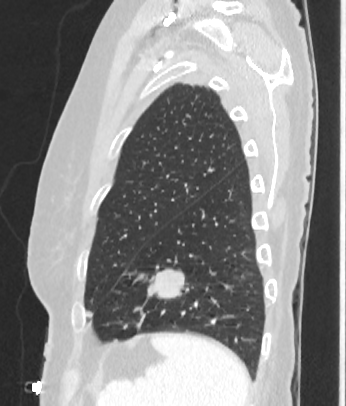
Thoracic CT, sagittal reformat, lung window (level -500, width 1500 HU).
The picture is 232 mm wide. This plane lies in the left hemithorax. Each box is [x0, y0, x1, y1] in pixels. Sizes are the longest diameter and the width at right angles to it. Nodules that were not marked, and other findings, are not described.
Description: This plane shows a solid nodule of about 27 x 20 mm in the left lower zone. It is of uniform soft-tissue density and hides the vessels within it. It lies within [148, 268, 183, 297].
Summary: Left lower zone: solid nodule, 27 mm.